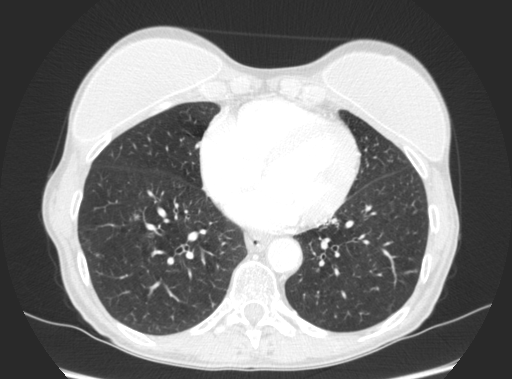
CT of the lungs, contrast-enhanced, series of seven axial images, cranial to caudal, lung window.
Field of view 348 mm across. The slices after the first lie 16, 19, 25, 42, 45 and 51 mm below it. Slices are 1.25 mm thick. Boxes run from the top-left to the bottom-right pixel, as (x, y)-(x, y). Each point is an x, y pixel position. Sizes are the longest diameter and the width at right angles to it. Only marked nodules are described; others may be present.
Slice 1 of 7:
There are two pulmonary nodules on this slice. (1) Nodule, 4 mm, in the right lower lung, peripheral, at (98, 256). (2) 5 mm nodule in the right lower zone, surrounded by aerated lung, within (134, 214)-(140, 219).
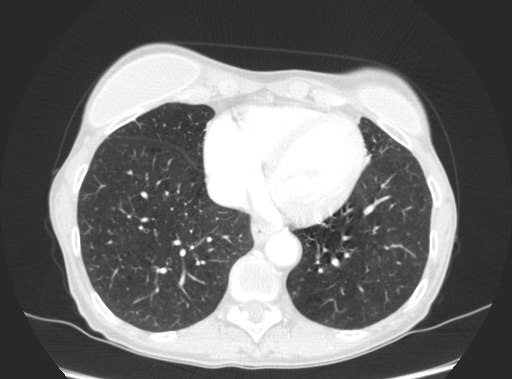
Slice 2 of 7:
A nodule is seen in the left lower zone, posterior; it measures about 3 mm on this slice. Location on the image: (294, 293).
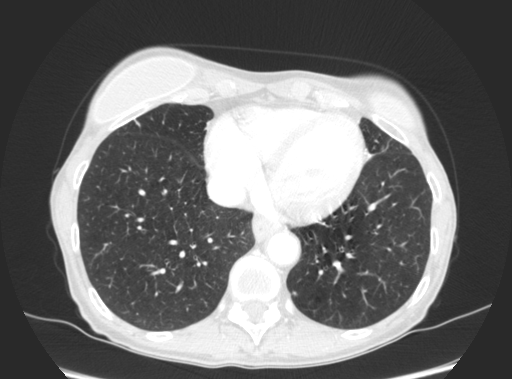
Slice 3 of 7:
This slice shows a nodule of about 5 x 3 mm in the lower zone of the left lung, posteriorly. It lies at (295, 293).
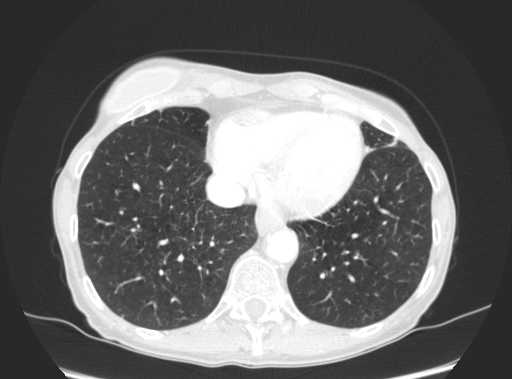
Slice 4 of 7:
There is a nodule in the right lower lung, posterior, measuring about 3 mm. It lies at (123, 315).
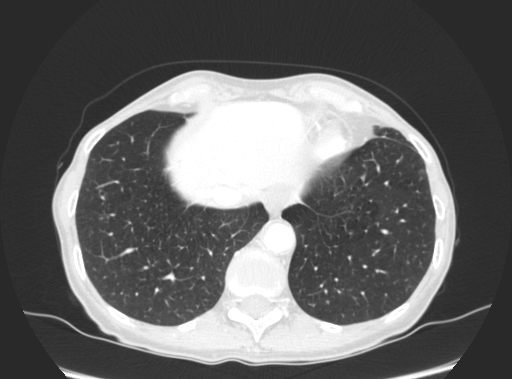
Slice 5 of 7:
There is a cluster of touching nodules or irregular nodule in the left lower lung, anteriorly, abutting the pleura, measuring about 5 mm. Its bounding box is (418, 168)-(424, 180).
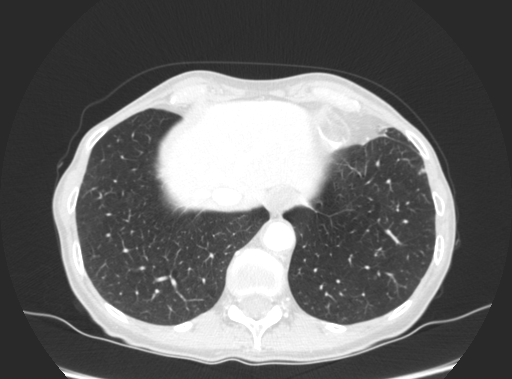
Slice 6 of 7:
There is a nodule in the left lower zone, anteriorly, abutting the pleura, measuring about 6 x 3 mm. Its bounding box is (418, 169)-(424, 175).
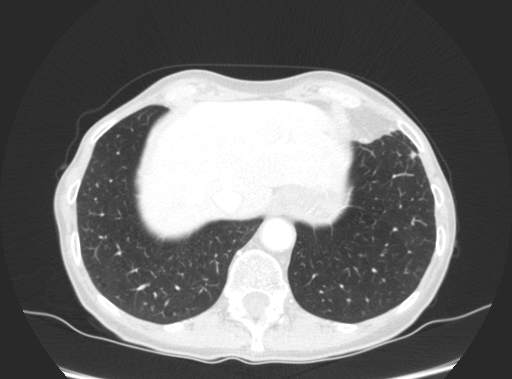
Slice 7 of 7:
There is a nodule in the lower zone of the left lung, anteriorly, against the costal pleura, measuring about 6 mm. It lies within (410, 150)-(418, 159).
Summary: These slices show multiple nodules in both lungs.